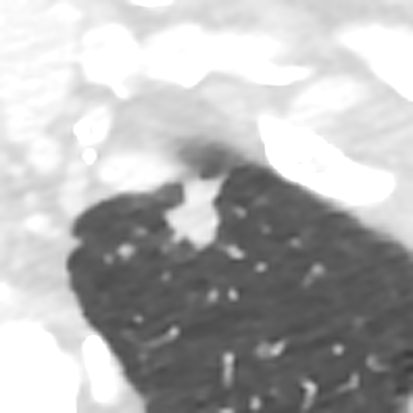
Thoracic CT, targeted axial image, lung window.
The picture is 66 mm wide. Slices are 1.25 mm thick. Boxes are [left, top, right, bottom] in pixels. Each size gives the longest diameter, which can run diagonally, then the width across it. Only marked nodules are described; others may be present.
There are two pulmonary nodules on this slice. (1) Nodule, 3 mm, within [121, 246, 137, 266]. (2) 12 x 8 mm solid nodule, close to the pleura, within [171, 175, 220, 245].